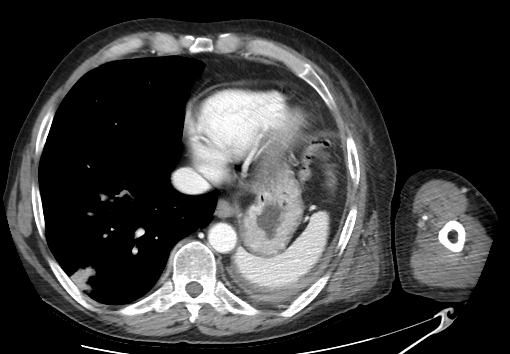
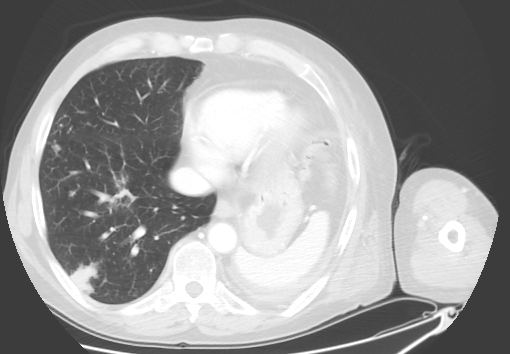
CT of the chest, contrast-enhanced, axial slice, mediastinal window, then lung window.
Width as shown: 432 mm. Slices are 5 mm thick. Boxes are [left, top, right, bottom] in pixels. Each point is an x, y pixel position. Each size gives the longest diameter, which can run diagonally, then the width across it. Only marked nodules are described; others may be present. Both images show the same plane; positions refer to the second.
- Findings: Two nodules are seen on this slice. (1) Nodule, 6 x 4 mm, in the right lung, at (57, 147). (2) Solid nodule, 29 x 23 mm, in the right lung, posteriorly, in contact with the chest wall pleura, within [71, 263, 98, 296].